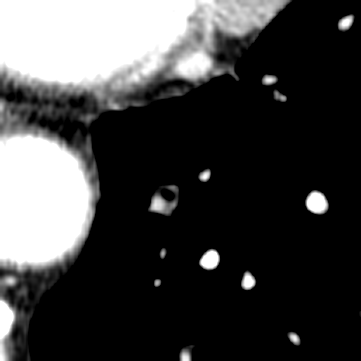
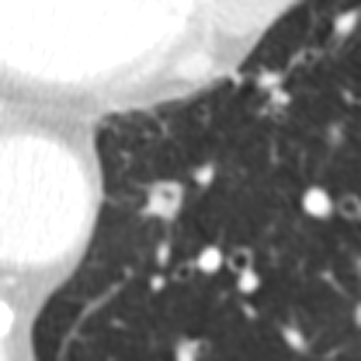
CT of the lungs, targeted transverse slice, shown in a soft-tissue window and a lung window.
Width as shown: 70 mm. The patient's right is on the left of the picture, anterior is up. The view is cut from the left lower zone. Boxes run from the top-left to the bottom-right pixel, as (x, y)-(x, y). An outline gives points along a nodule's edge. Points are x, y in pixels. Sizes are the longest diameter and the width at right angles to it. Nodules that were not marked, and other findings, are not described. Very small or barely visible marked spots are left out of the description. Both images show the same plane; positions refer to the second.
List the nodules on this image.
At least two nodules are seen on this slice. (1) 10 x 9 mm solid pulmonary nodule in the lower zone of the left lung, surrounded by aerated lung, within (142, 181)-(186, 228). (2) Pulmonary nodule, 5 mm, in the left lung, surrounded by aerated lung, outline (213, 167) (195, 171) (192, 179) (198, 189) (214, 182) (217, 171).